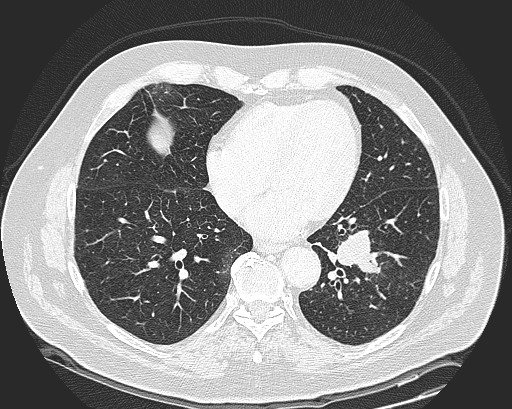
CT of the lungs with intravenous contrast, an overview slice, then enlarged views.
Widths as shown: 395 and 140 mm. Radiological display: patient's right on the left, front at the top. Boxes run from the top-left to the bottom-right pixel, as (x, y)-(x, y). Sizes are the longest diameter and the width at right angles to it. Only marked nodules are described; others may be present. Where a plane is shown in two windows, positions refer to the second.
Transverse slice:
There is a solid mass in the left lung, measuring about 33 x 27 mm. Position: (338, 231)-(370, 273).
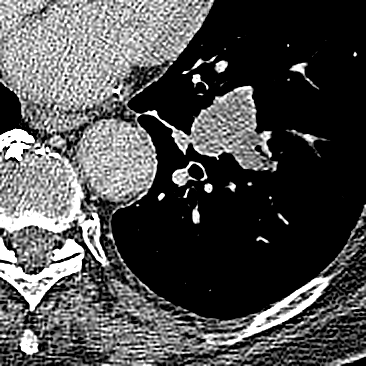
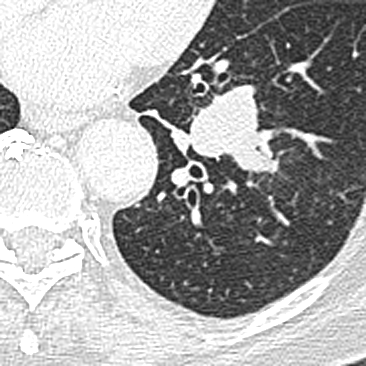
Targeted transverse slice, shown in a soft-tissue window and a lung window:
About 33 x 27 mm here. It is dense throughout, with no ground-glass part. On the soft-tissue window it remains visible, about 70 HU. Location on the image: (192, 87)-(258, 173).
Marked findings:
Solid mass in the left lung, up to 33 mm on these images.